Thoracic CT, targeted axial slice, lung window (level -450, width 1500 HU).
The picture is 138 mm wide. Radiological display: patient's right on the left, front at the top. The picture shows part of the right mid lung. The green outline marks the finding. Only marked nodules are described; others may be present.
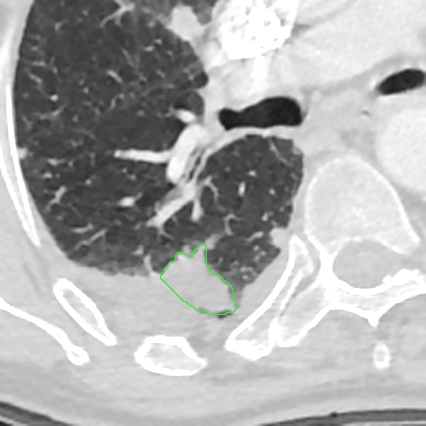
This slice shows a solid lung nodule of about 26 x 19 mm in the right mid zone.